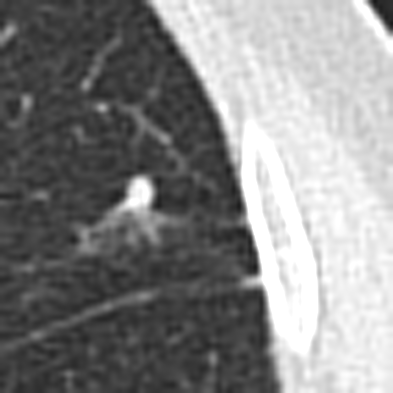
Chest CT, magnified axial image, lung window (level -550, width 1400 HU).
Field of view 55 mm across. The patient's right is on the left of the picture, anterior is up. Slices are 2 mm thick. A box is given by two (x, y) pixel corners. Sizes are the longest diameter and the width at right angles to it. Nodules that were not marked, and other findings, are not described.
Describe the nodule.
Solid nodule in the lung, about 6 mm.
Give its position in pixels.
It lies within (122, 177)-(154, 213).